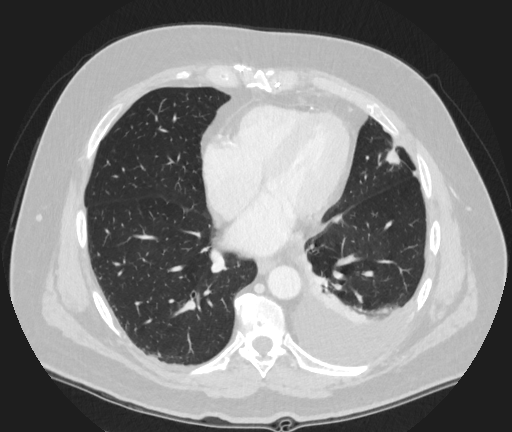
Chest CT, series of five axial images, cranial to caudal, lung window settings.
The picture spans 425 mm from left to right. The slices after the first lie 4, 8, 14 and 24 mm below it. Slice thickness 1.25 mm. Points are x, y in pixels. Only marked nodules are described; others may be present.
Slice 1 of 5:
This slice shows a solid nodule of about 15 by 13 mm in the left lower zone, anterior. It is of uniform soft-tissue density and hides the vessels within it. It lies at (393, 158).
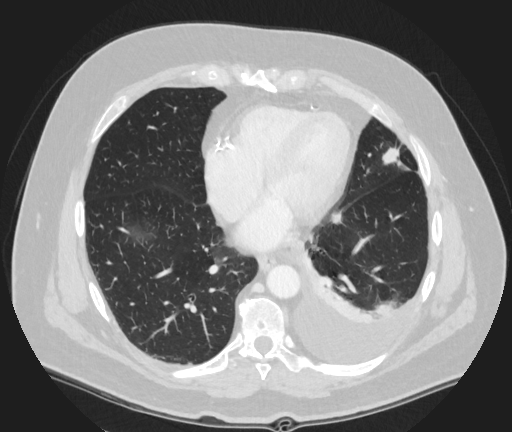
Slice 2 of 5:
This slice shows a solid nodule of about 19 by 13 mm in the left lower zone, anteriorly. Position: (391, 156).
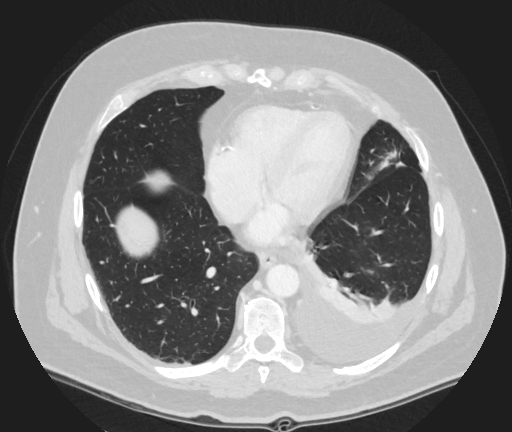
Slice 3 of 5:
There is an elongated opacity in the lower zone of the left lung, anterior, measuring about 22 by 7 mm. Position: (391, 155).
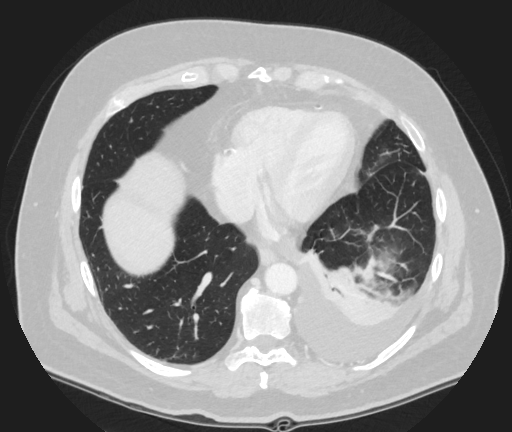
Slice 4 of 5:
Solid nodule in the left lower zone, about 4 mm. It is larger on the slices above. Position: (370, 175).
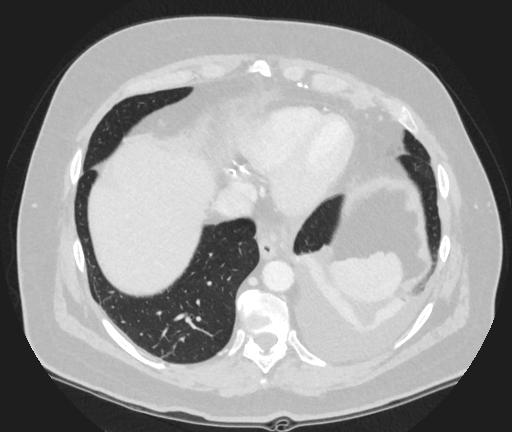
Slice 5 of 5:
No marked nodule on this slice.
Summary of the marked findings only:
Two nodules are seen on these slices in the left lung.